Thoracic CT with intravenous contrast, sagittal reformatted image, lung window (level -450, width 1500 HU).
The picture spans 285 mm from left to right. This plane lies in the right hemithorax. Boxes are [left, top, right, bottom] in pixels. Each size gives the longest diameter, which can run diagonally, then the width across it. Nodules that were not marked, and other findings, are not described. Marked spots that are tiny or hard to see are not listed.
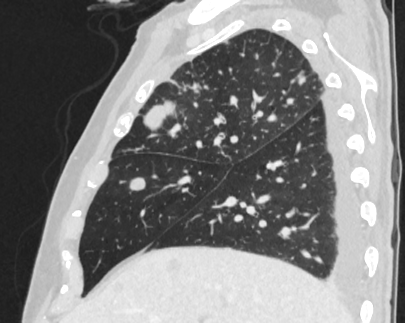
FINDINGS: There is a solid lung nodule in the right lung, anterior, measuring about 1.1 x 0.9 cm. Its bounding box is [131, 178, 145, 190].
Impression: Solid lung nodule in the right lung, 1.1 cm.